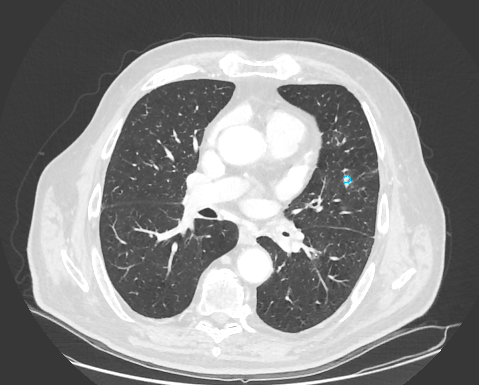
CT of the chest, axial image, lung window (level -600, width 1500 HU).
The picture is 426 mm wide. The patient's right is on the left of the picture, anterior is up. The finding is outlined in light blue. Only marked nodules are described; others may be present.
- Findings: Nodule in the left mid lung, away from the chest wall, about 6 mm.